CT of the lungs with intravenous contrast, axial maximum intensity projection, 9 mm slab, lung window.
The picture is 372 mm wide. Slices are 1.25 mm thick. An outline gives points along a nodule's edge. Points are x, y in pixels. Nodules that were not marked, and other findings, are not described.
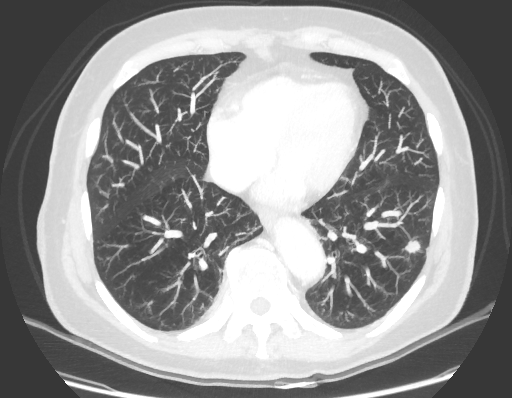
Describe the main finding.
This projection shows a solid pulmonary nodule of about 1.3 x 1.0 cm in the left lower zone.
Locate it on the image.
Its edge follows 404,248 409,253 415,253 421,250 420,243 416,240 408,241.